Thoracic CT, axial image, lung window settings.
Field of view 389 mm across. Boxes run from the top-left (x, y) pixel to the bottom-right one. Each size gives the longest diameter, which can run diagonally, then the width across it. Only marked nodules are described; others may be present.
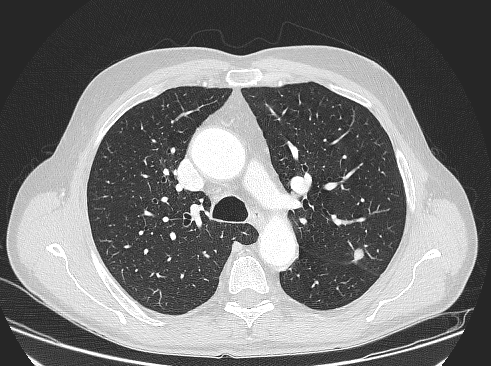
Findings: A solid pulmonary nodule is seen in the left lung, posterior; it measures about 10 by 8 mm on this slice. Position: (354, 248) to (363, 260).